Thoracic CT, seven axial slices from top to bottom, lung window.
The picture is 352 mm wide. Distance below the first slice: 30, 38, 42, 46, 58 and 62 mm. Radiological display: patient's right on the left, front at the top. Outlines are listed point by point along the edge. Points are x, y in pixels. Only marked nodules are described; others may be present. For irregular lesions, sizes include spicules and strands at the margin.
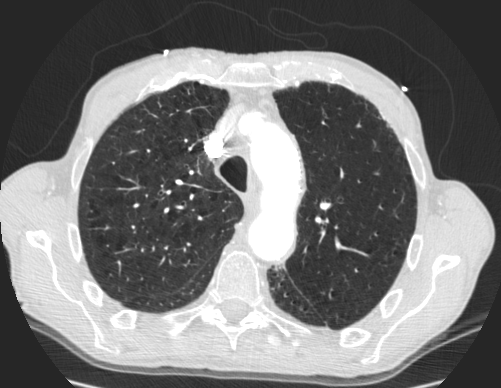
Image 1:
No nodule is recorded at this level.
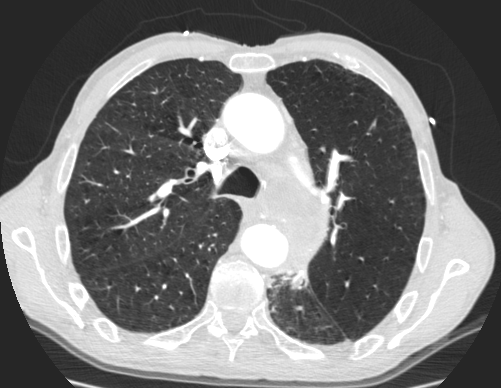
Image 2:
Lobulated or irregular solid mass in the left lung, against the mediastinum or hilum, about 68 by 42 mm. It is dense throughout, with no ground-glass part. Outline: 280,175 269,180 261,200 272,215 288,219 292,230 292,263 306,268 307,259 326,223 324,205 316,203 295,180.
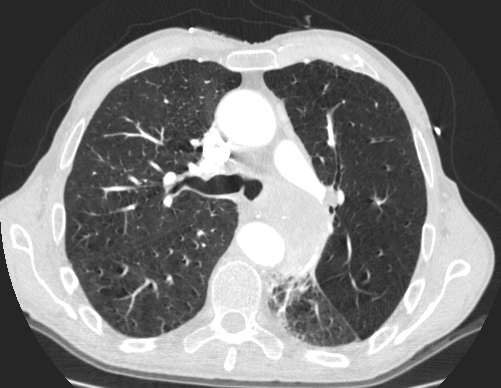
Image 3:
It measures about 62 by 47 mm on this slice. Outline: 278,183 259,197 256,208 262,218 273,224 287,239 289,243 289,255 283,270 289,270 301,266 314,251 322,227 323,213 313,197.
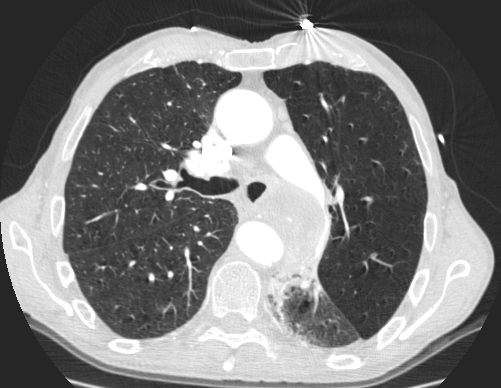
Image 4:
About 70 by 44 mm here. This is its widest level. Its edge follows 270,176 268,191 260,203 259,212 265,222 285,230 289,247 280,273 293,273 315,256 323,230 323,215 309,192.
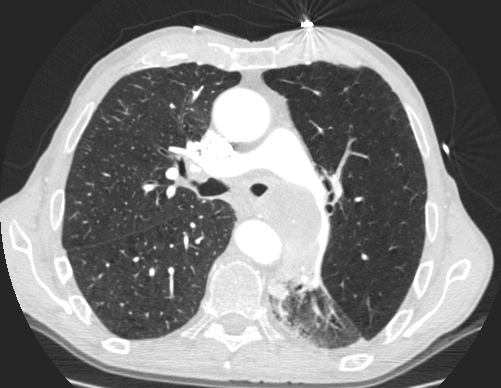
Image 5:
It measures about 58 by 36 mm on this slice. Its outline runs through 269,180 272,194 262,199 262,205 268,217 282,230 286,238 286,251 308,252 317,237 321,223 321,215 314,197 309,190 295,183.
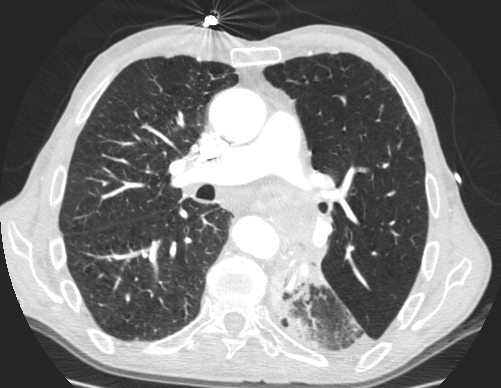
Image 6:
The mass measures about 49 by 35 mm here. Its outline runs through 261,189 258,200 254,206 257,211 266,215 281,233 283,240 286,242 307,240 314,230 318,213 318,207 310,196 303,191 287,186 267,185.
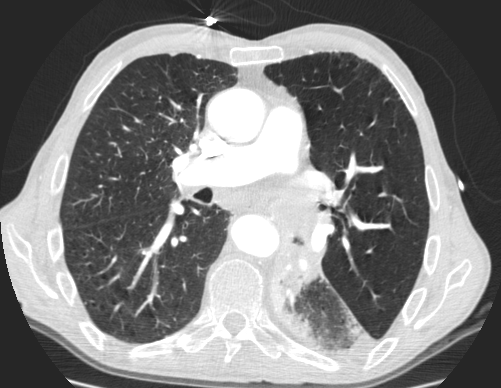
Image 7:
At this level it is about 33 by 31 mm. It is larger on the slices above. Outline: 278,195 279,201 272,207 272,217 282,235 300,234 307,231 314,225 317,210 313,204 288,193.
Impression: Solid mass in the left lung. It has a volume of about 48 mL and a craniocaudal extent of 35 mm.